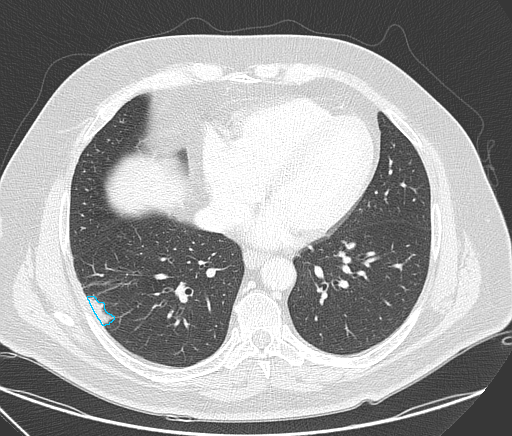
CT of the chest with intravenous contrast, axial slice, lung window (level -600, width 1500 HU).
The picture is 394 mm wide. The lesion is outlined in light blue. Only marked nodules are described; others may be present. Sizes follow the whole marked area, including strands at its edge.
Solid mass in the right lower zone, posteriorly, about 26 x 10 mm.